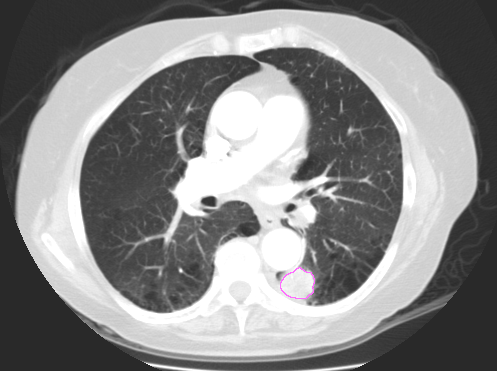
CT of the lungs, transverse slice, lung window settings.
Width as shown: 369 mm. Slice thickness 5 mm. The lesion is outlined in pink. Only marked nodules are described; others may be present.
On this image: A solid lung nodule is seen in the mid zone of the left lung, posteriorly; it measures about 25 by 22 mm on this slice. It is dense throughout, with no ground-glass part.
Impression: 25 mm solid lung nodule in the mid zone of the left lung.